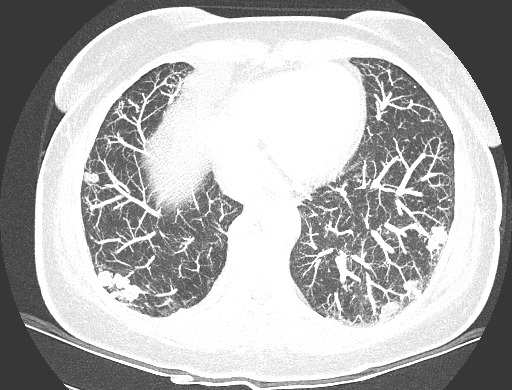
CT of the lungs, contrast-enhanced, axial MIP over 12 mm, lung window (level -600, width 1500 HU).
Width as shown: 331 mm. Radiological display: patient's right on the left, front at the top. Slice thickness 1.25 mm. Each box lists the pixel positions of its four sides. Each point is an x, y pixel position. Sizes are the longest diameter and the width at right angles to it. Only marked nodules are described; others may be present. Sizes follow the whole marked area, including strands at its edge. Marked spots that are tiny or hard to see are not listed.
This projection shows at least seven lesions. (1) Nodule, 12 x 10 mm, in the basal zone of the right lung, within left=84, top=171, right=99, bottom=184. (2) 34 x 17 mm irregular mass or group of merging nodules in the right basal lung, posterior, within left=96, top=270, right=145, bottom=301. (3) Nodule, 4 mm, in the basal zone of the right lung, posterior, at (166, 302). (4) 6 mm nodule in the basal zone of the left lung, within left=360, top=170, right=368, bottom=176. (5) Solid nodule, 18 x 12 mm, in the left basal lung, posteriorly, within left=378, top=300, right=401, bottom=322. (6) Solid nodule, 15 x 13 mm, in the lower zone of the left lung, posteriorly, within left=403, top=280, right=423, bottom=301. (7) Nodule, 20 x 14 mm, in the left lower zone, within left=424, top=225, right=449, bottom=253.